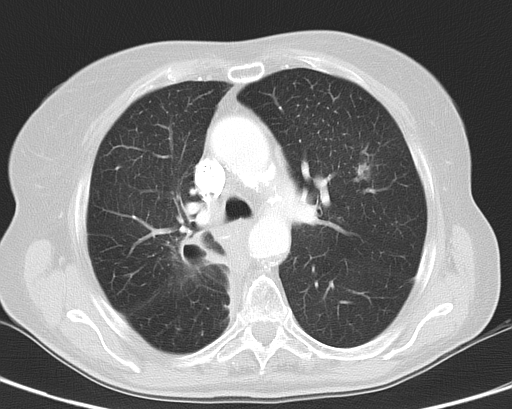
Thoracic CT with intravenous contrast, transverse slice, lung window (level -500, width 1500 HU).
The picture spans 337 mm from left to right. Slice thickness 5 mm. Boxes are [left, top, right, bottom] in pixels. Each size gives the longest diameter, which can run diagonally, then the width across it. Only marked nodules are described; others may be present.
Solid nodule in the left lung, about 10 x 10 mm. Location on the image: [358, 164, 369, 178].